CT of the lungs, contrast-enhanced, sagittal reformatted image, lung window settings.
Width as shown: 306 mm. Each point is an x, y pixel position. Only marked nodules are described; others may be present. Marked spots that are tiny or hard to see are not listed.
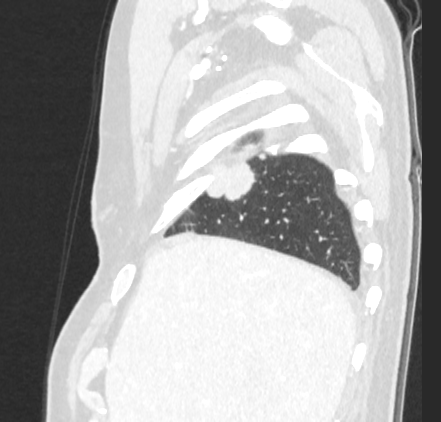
This plane shows a nodule of about 5 mm in the lung. Position: (262, 157).